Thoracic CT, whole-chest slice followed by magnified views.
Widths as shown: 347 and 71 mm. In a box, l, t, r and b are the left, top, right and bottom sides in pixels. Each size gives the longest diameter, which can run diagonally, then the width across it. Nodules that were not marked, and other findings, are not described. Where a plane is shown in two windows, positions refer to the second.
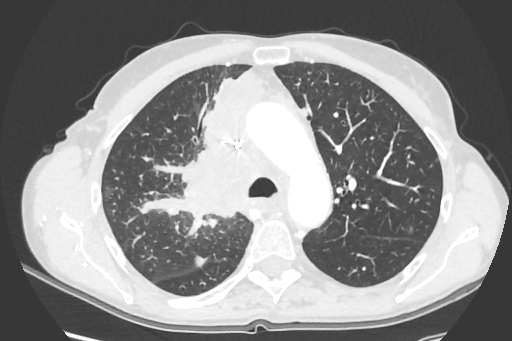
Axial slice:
This slice shows a solid nodule of about 9 mm in the upper zone of the right lung, posteriorly, surrounded by aerated lung. It lies within l=195, t=256, r=206, b=267.
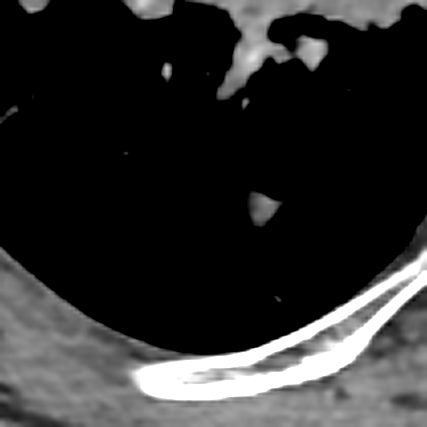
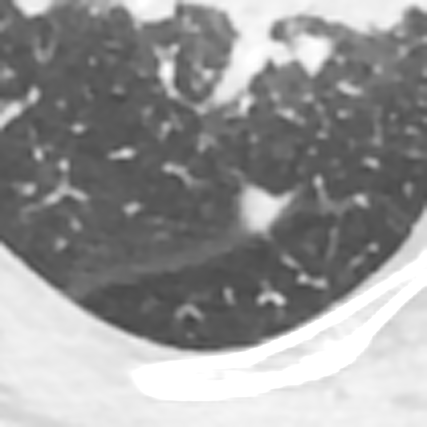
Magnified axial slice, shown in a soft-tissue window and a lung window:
Solid nodule in the lung, away from the chest wall, about 9 mm. It lies within l=240, t=189, r=287, b=235.
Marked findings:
Solid nodule in the upper zone of the right lung, up to 9 mm on these images.